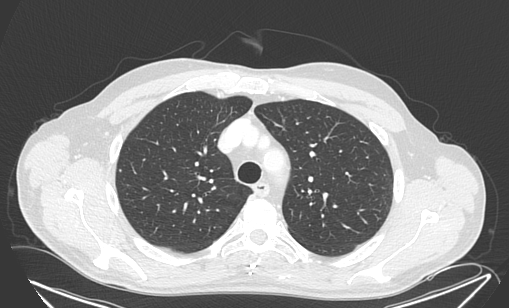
Chest CT, transverse slice through the upper lungs, lung window (level -600, width 1500 HU).
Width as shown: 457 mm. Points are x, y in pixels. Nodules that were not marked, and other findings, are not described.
This slice shows a nodule of about 4 mm in the right upper lobe. It lies at (119, 170).